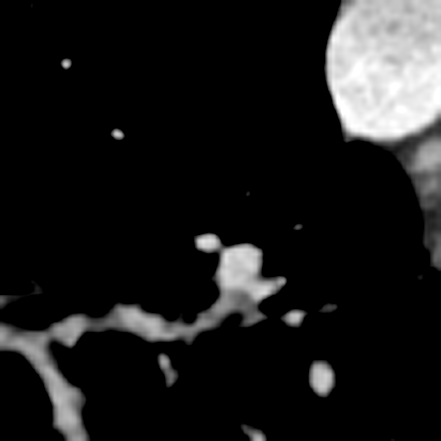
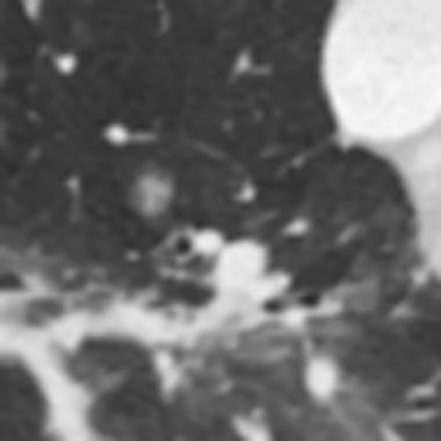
Chest CT, enlarged axial image, shown in a soft-tissue window and a lung window.
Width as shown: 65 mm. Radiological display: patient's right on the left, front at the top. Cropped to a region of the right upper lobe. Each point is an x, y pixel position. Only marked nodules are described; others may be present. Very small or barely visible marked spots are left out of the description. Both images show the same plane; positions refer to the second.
FINDINGS: Pure ground-glass pulmonary nodule in the right upper lobe, surrounded by aerated lung, about 6 mm. It disappears on the mediastinal window. Position: (152, 200).
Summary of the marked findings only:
Right upper lobe: ground-glass pulmonary nodule, mean diameter 6 mm.